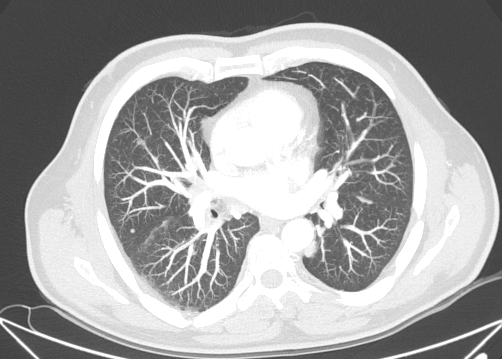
Chest CT with intravenous contrast, axial MIP over 10 mm, lung window settings.
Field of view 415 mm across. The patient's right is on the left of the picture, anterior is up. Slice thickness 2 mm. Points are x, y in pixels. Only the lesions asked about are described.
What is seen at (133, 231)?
Nodule in the right mid zone, about 5 mm.
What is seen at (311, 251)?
Solid lesion in the mid zone of the left lung, posterior, about 16 x 12 mm.